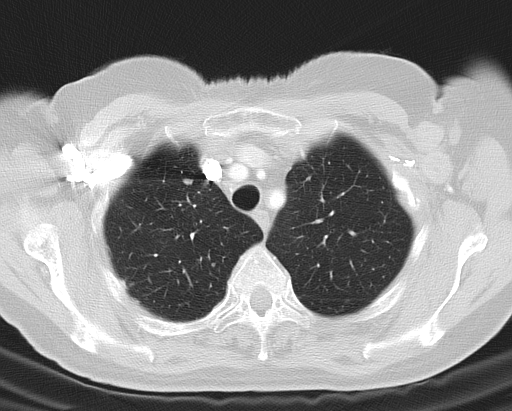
CT of the chest, axial image at the level of the upper lung zones, lung window settings.
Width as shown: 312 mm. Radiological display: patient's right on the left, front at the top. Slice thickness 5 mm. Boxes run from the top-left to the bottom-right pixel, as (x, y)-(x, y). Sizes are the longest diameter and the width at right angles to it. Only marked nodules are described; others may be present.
- Findings: A nodule is seen in the right upper zone, anterior; it measures about 0.6 x 0.5 cm on this slice.
- Position: It lies within (183, 178)-(193, 185).
- Impression: Nodule in the right upper zone, mean diameter 0.6 cm.